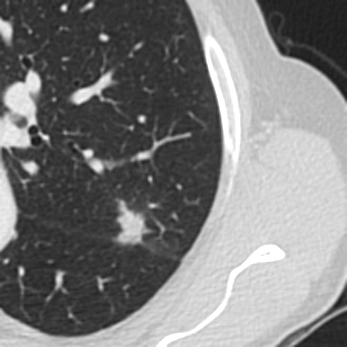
Chest CT, axial slice, magnified, lung window settings.
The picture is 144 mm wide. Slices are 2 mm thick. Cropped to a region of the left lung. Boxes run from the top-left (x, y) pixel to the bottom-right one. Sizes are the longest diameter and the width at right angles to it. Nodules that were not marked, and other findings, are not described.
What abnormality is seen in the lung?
There is a solid nodule in the left lung, measuring about 20 by 15 mm.
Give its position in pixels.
Its bounding box is (115, 201) to (149, 245).